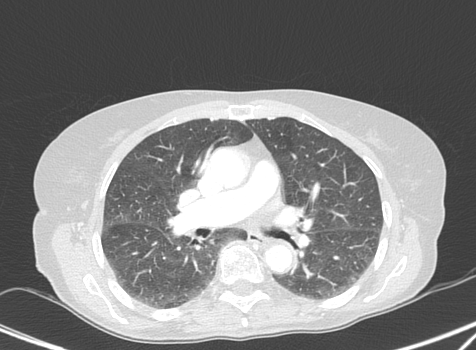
Chest CT, contrast-enhanced, five axial slices from top to bottom, lung window.
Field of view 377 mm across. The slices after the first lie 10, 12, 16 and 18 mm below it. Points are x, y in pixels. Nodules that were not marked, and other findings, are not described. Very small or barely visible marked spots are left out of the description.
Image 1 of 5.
This slice shows two pulmonary nodules. (1) Nodule, 3 mm, in the right mid zone, surrounded by aerated lung, at (147, 230). (2) 4 mm nodule in the left lung, posteriorly, at (353, 279).
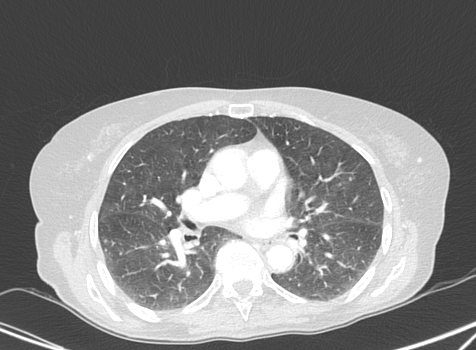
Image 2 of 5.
This slice shows at least two nodules. (1) Nodule, 3 mm, in the right mid lung, subpleural, at (105, 241). (2) 3 mm nodule in the left mid zone, away from the chest wall, at (351, 179).
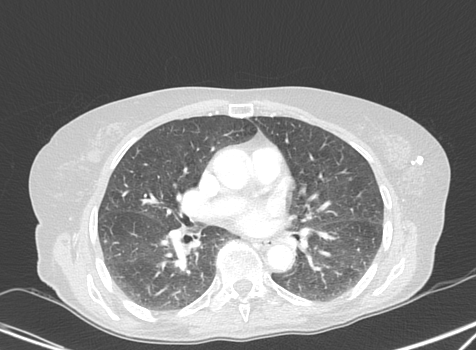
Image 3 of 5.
Nodule in the right mid zone, about 2 mm. It lies at (106, 242).
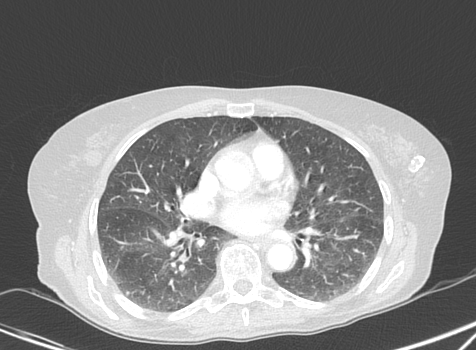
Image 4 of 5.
This slice shows a nodule of about 4 mm in the right lung, posteriorly, in contact with the chest wall pleura. Location on the image: (128, 293).
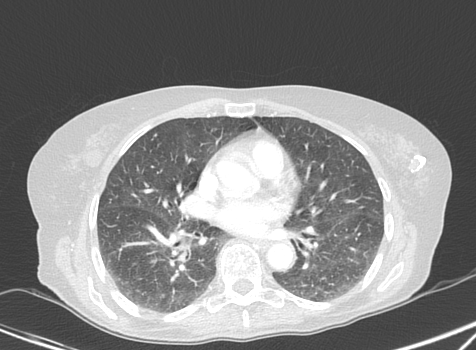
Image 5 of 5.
Two nodules are seen on this slice. (1) Nodule, 3 mm, in the right lung, anterior, subpleural, at (156, 135). (2) 3 mm nodule in the right lung, posteriorly, at (163, 294).
Conclusion: Multiple pulmonary nodules in both lungs.